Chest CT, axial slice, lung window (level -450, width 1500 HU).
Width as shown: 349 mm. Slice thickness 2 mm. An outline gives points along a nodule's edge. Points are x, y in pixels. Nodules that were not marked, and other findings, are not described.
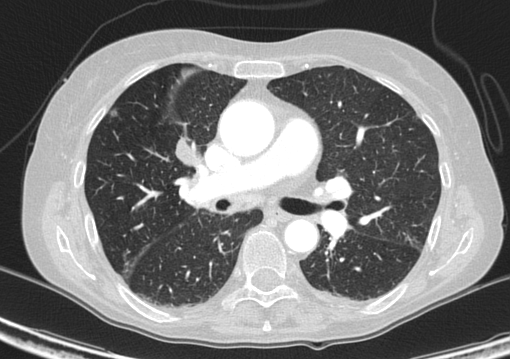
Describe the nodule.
A solid nodule is seen in the right mid lung, abutting the mediastinal or hilar structures; it measures about 20 by 13 mm on this slice.
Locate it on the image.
Its outline runs through 182,139 176,147 177,156 184,163 188,165 194,165 194,163 198,161 197,156 194,151 191,150.